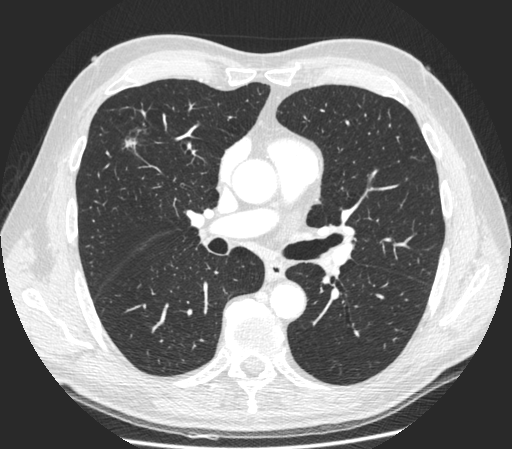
Thoracic CT, axial image, lung window (level -550, width 1400 HU).
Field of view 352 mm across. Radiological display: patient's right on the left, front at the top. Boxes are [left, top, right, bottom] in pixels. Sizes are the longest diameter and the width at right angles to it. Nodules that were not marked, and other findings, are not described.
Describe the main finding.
A solid lung nodule is seen in the right mid zone, anteriorly; it measures about 9 x 6 mm on this slice. It is larger on the slices below.
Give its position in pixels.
Position: [125, 139, 136, 147].